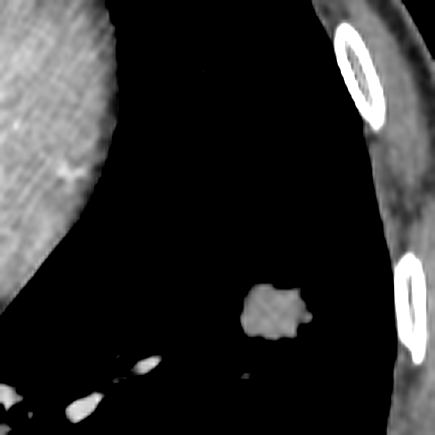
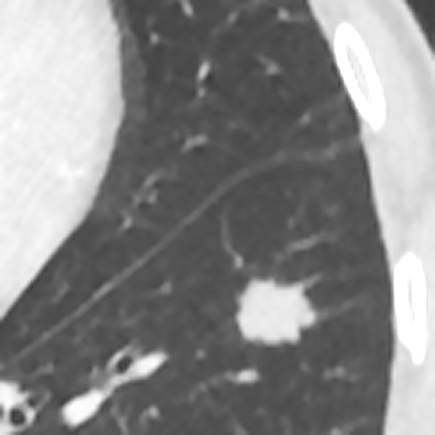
CT of the chest, transverse slice, magnified, mediastinal window, then lung window.
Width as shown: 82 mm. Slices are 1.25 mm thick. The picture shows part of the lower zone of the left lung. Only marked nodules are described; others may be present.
FINDINGS: This slice shows a solid nodule of about 16 by 15 mm in the left lower zone.
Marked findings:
Lower zone of the left lung: solid nodule, 16 mm.